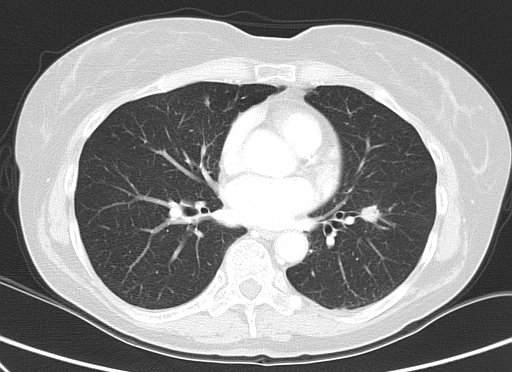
CT of the lungs, whole-chest slice followed by magnified views.
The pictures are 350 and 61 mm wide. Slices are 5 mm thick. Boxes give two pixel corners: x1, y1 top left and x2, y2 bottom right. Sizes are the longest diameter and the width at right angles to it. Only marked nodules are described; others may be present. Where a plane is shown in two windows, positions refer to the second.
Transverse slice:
A nodule is seen in the left lung, away from the chest wall; it measures about 14 x 13 mm on this slice. Location on the image: x1=361 y1=205 x2=380 y2=223.
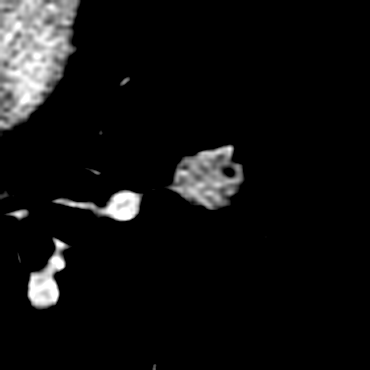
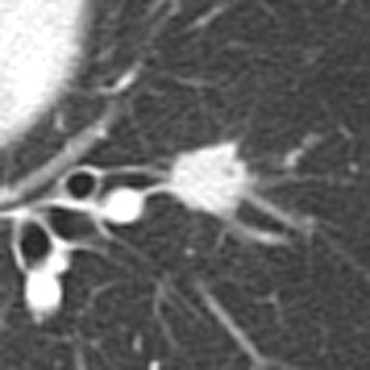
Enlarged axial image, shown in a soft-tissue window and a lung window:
It measures about 14 x 13 mm on this slice. Position: x1=170 y1=141 x2=253 y2=219.
IMPRESSION: Nodule in the left lung, up to 14 mm on these images.